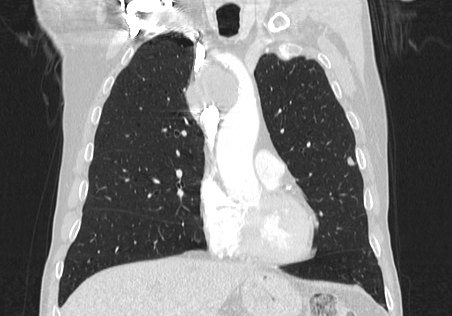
CT of the lungs, coronal reformatted image, lung window settings.
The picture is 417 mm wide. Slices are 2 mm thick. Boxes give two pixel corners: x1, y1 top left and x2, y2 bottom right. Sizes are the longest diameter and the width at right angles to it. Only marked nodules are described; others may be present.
- Findings: A solid nodule is seen in the left mid zone; it measures about 9 by 6 mm on this plane.
- Position: Its bounding box is x1=348 y1=156 x2=355 y2=164.
- Impression: Solid nodule in the left mid lung, mean diameter 7 mm.